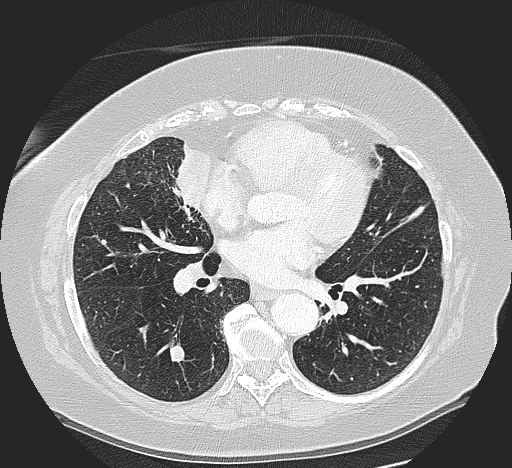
CT of the chest, contrast-enhanced, axial image, lung window settings.
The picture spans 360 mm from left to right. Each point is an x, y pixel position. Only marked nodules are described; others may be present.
{"findings": "Two lesions are seen on this slice. (1) 12 x 10 mm solid nodule in the right lung, posteriorly, away from the chest wall, at (177, 354). (2) 44 x 25 mm solid mass in the mid zone of the right lung, anteriorly, at (194, 174).", "impression": "Two pulmonary lesions in the right lung, the largest 44 mm on this slice."}